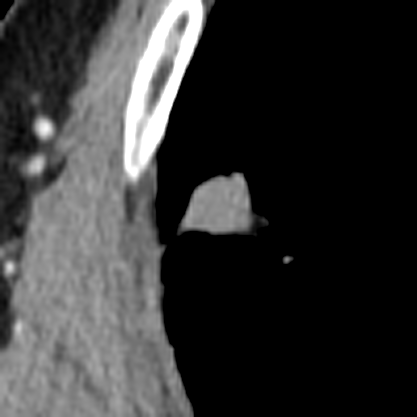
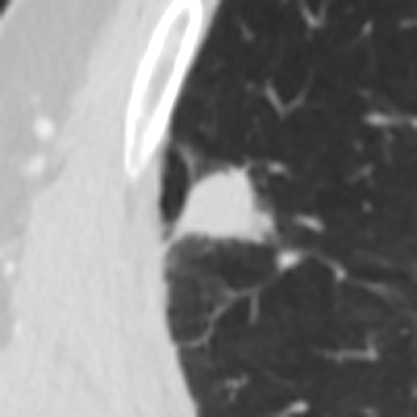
Chest CT, enlarged axial slice, shown in a soft-tissue window and a lung window.
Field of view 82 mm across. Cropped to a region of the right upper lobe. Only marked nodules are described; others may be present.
There is a solid lung nodule in the right upper lobe, measuring about 16 x 14 mm. It is of soft-tissue attenuation, about 60 HU.